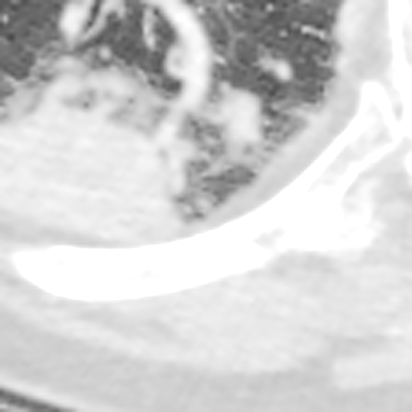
Thoracic CT, six magnified axial slices from top to bottom, lung window.
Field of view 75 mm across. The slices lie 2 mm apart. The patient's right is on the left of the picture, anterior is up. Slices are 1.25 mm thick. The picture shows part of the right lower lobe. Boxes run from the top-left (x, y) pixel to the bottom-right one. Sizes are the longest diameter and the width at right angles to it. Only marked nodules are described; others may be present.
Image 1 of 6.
Solid nodule in the right lower lobe, about 10 x 8 mm. Its bounding box is (221, 92) to (260, 146).
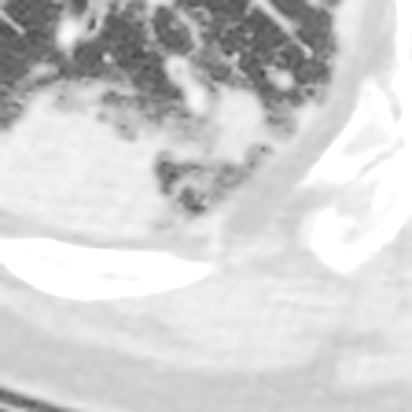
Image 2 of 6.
About 12 x 9 mm here. Position: (217, 96) to (260, 157).
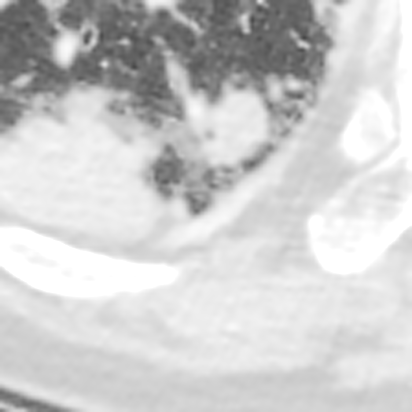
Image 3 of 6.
At this level it is about 15 x 10 mm. It is dense throughout, with no ground-glass part. Location on the image: (204, 93) to (268, 165).
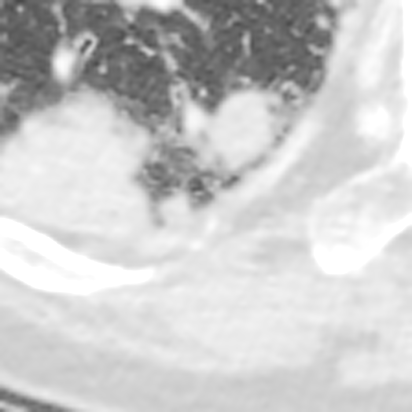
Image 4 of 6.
About 15 x 11 mm here. Its bounding box is (210, 92) to (275, 168).
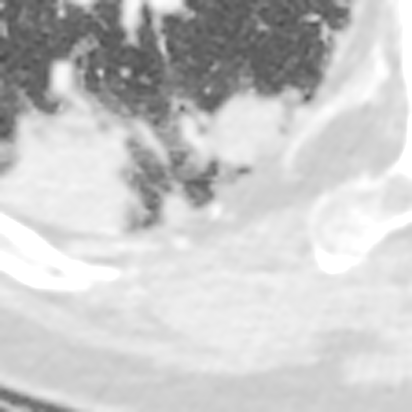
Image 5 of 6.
About 16 x 10 mm here. Position: (210, 92) to (286, 164).
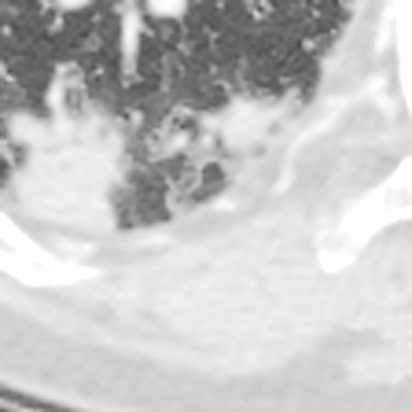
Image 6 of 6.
The nodule measures about 11 x 10 mm here. Location on the image: (221, 99) to (278, 153).
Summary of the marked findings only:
Solid nodule in the right lower lobe, up to 16 mm on these images.